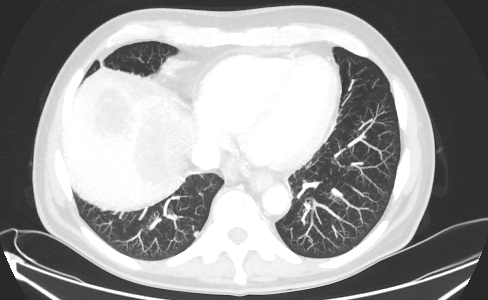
Thoracic CT with intravenous contrast, axial maximum intensity projection, 11 mm slab, lung window (level -550, width 1400 HU).
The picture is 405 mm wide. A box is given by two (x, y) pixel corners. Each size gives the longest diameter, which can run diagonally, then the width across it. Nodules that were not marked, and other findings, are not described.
A solid nodule is seen in the right basal zone, posteriorly; it measures about 7 mm on this projection. Position: (193, 231)-(200, 238).